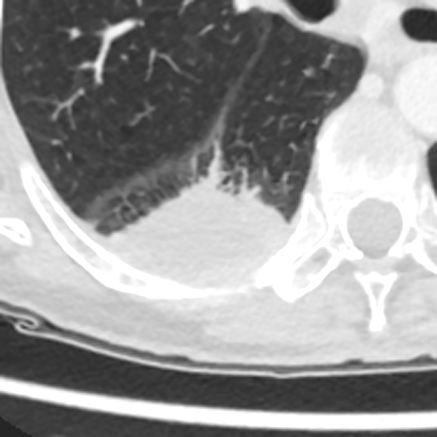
Chest CT, targeted axial slice, lung window settings.
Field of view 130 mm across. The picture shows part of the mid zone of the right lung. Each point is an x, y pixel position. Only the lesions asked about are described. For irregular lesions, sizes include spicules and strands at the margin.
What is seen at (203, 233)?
Lung mass in the right mid lung, about 55 by 42 mm.